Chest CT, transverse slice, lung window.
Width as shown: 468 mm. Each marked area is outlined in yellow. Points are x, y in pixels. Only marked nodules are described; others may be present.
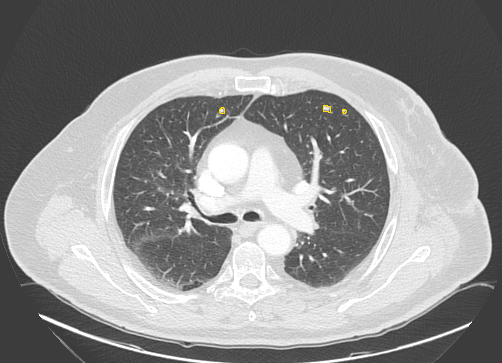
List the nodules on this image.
There are three pulmonary nodules on this slice. (1) 0.4 x 0.4 cm nodule in the right lung, anterior, peripheral, at (222, 110). (2) Nodule, 0.7 x 0.6 cm, in the left lung, anteriorly, at (326, 108). (3) 0.3 x 0.2 cm nodule in the left lung, anterior, close to the pleura, at (344, 111).